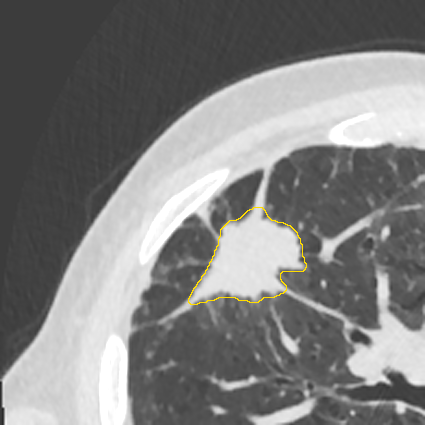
Chest CT, axial slice, magnified, lung window.
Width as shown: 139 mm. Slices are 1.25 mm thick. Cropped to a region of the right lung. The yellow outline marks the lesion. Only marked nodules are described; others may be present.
Description: Solid lung mass in the right lung, about 41 by 28 mm. It is of uniform soft-tissue density and hides the vessels within it.
IMPRESSION: 41 mm solid lung mass in the right lung.